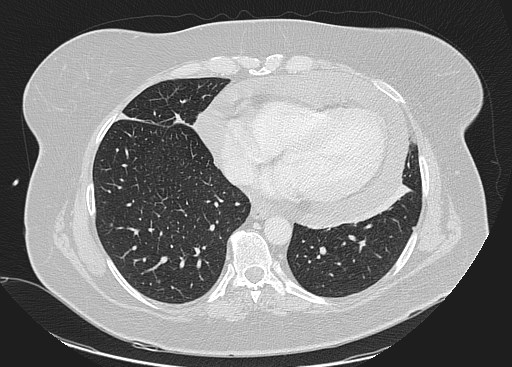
CT of the chest, contrast-enhanced, axial slice at the level of the lower lung zones, lung window settings.
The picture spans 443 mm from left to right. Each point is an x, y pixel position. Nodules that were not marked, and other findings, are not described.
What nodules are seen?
This slice shows two pulmonary nodules. (1) 4 mm nodule in the right lower zone, posteriorly, at (159, 281). (2) 4 mm nodule in the left lower lung, against the costal pleura, at (413, 227).